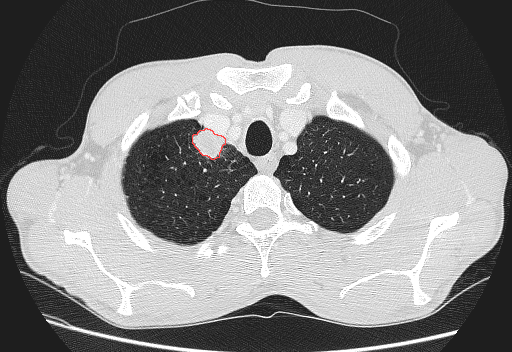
CT of the chest, transverse slice, lung window (level -450, width 1500 HU).
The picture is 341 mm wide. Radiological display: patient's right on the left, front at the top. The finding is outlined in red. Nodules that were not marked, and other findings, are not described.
Solid pulmonary nodule in the right apical zone, anterior, against the mediastinum or hilum, about 22 by 17 mm.